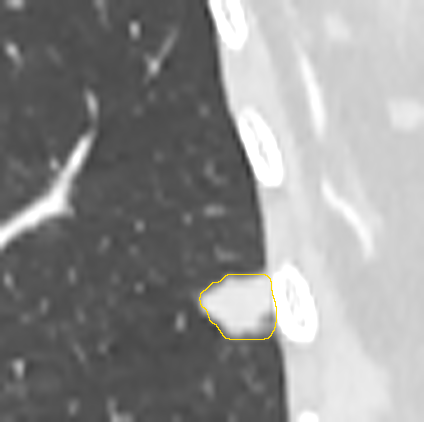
Chest CT, coronal reformatted image, magnified, lung window.
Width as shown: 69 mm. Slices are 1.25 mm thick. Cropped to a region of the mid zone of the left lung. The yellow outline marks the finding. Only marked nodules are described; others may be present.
{"findings": "This plane shows a round solid lung nodule of about 13 x 12 mm in the left mid lung.", "impression": "Solid lung nodule in the left mid lung, 13 mm."}